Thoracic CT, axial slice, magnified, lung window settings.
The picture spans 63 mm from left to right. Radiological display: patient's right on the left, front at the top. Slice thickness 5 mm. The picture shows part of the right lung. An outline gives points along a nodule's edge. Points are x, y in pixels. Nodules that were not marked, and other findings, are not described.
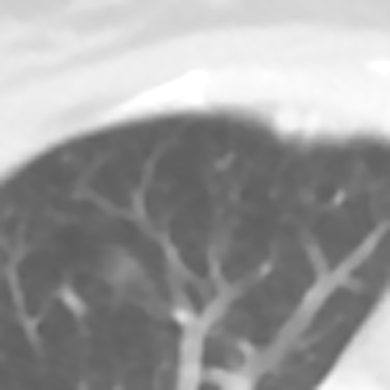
Description: There is a nodule in the right lung, measuring about 8 by 6 mm. Its edge follows 108,259 114,289 148,283 148,271 131,254 115,253.